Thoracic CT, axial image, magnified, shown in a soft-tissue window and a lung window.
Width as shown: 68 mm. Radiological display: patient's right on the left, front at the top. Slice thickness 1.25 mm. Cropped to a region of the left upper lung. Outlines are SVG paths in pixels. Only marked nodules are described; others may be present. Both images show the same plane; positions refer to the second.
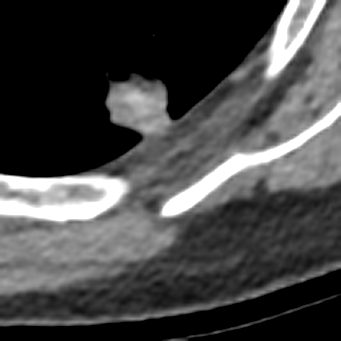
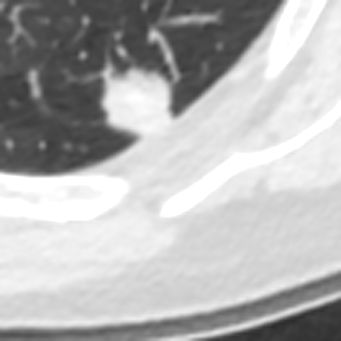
There is a solid nodule in the left upper lung, abutting the pleura, measuring about 15 x 15 mm. On the soft-tissue window it remains visible, about 60 HU. Outline: M109 79L105 87L109 127L144 137L169 126L173 91L162 76L145 69H123Z.